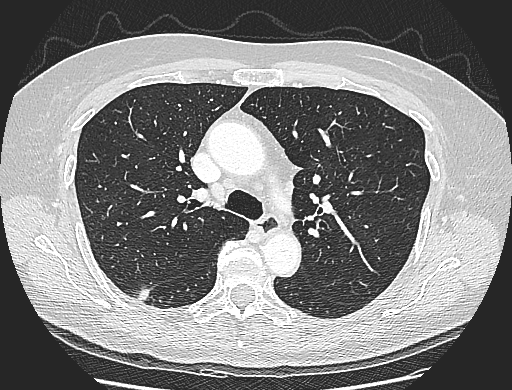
CT of the lungs, axial slice, lung window (level -500, width 1500 HU).
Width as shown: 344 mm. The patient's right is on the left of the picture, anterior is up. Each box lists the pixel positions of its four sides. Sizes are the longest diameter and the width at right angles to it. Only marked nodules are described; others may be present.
- Findings: A solid nodule is seen in the right lung, posterior; it measures about 1.0 x 0.7 cm on this slice. This slice passes near its upper edge.
- Position: left=138, top=289, right=149, bottom=301.